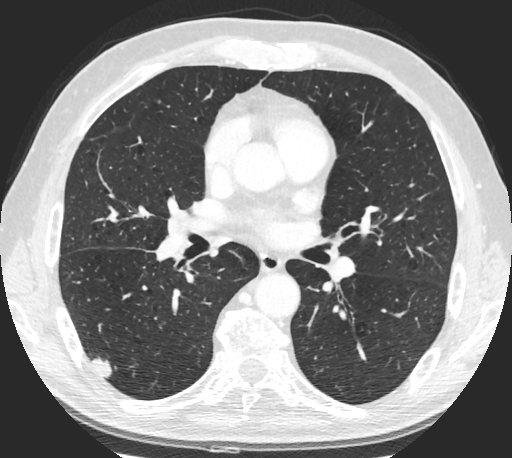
CT of the chest, series of four axial images, cranial to caudal, lung window settings.
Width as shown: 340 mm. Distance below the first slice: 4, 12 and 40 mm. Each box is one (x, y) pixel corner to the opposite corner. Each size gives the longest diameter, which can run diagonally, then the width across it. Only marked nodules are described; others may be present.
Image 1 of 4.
Solid nodule in the right lung, posterior, about 15 x 11 mm. Its bounding box is (92, 358) to (111, 377).
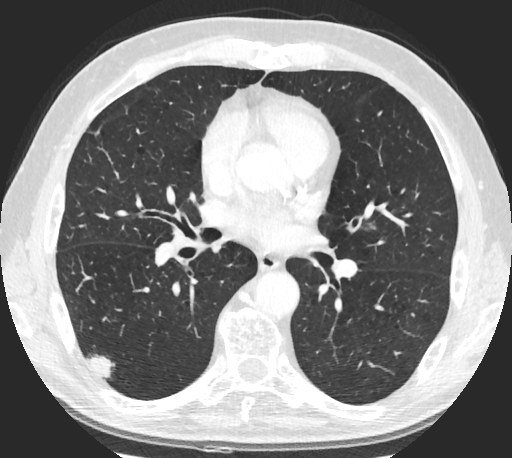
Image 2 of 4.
Solid nodule in the right lung, posterior, against the costal pleura, about 18 x 13 mm. It lies within (88, 356) to (114, 377).
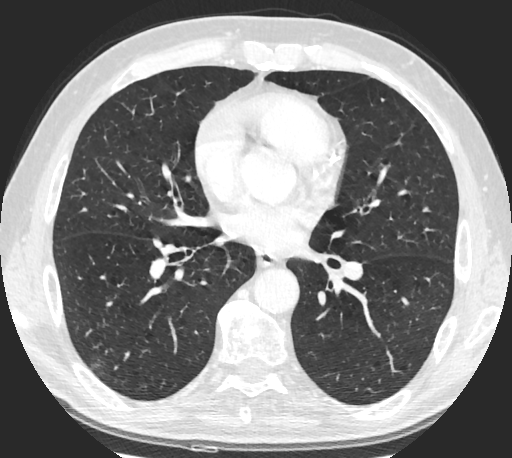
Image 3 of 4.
No nodule is recorded at this level.
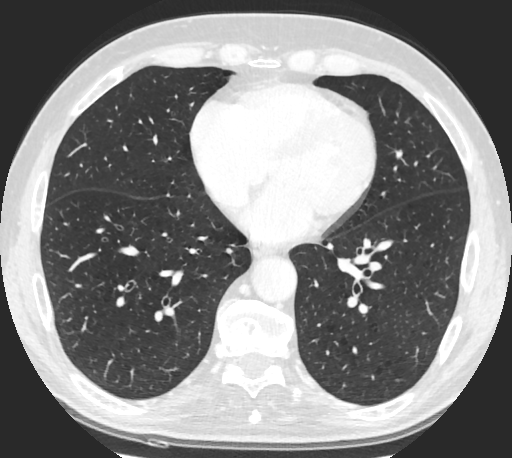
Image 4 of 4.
No nodule is marked on this slice.
Summary: Solid nodule in the right lung, up to 18 mm on these images.